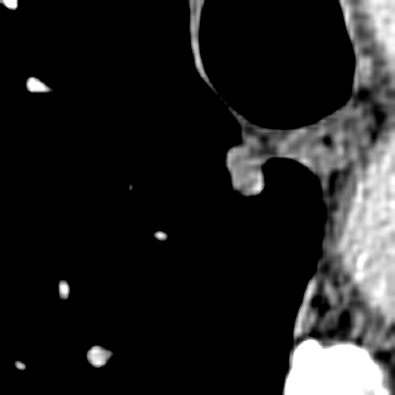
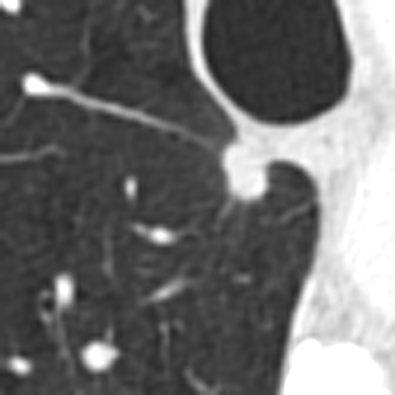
CT of the lungs, enlarged axial slice, shown in a soft-tissue window and a lung window.
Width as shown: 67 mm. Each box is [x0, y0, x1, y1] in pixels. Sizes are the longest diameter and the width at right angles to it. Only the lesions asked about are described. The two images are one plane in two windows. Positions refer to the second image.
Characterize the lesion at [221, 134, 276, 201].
Solid nodule, about 12 by 9 mm. It is of uniform soft-tissue density and hides the vessels within it.